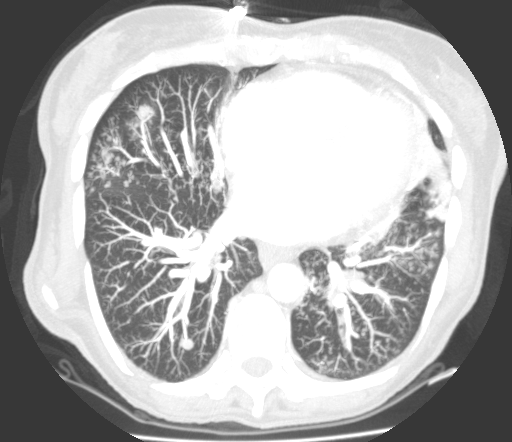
CT of the lungs, contrast-enhanced, 10 mm axial MIP, lung window (level -600, width 1500 HU).
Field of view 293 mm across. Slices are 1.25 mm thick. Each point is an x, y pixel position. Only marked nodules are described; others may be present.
Description: Rounded solid pulmonary nodule in the right lung, posteriorly, about 9 mm. Location on the image: (188, 345).
Summary: Right lung: solid pulmonary nodule, 9 mm.